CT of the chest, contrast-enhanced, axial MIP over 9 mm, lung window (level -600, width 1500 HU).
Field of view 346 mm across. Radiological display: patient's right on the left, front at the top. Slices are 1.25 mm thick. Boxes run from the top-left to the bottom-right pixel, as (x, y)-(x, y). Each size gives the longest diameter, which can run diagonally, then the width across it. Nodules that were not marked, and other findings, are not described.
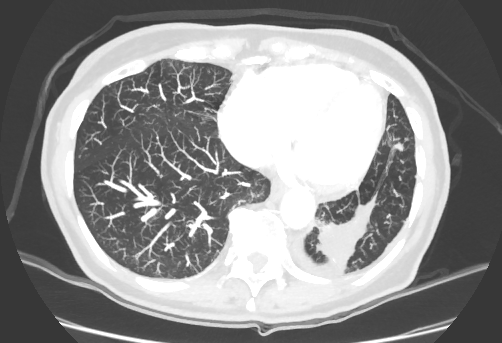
Description: Solid nodule in the left lower zone, about 8 mm. Its bounding box is (393, 142)-(404, 151).
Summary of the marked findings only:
8 mm solid nodule in the left lower lung.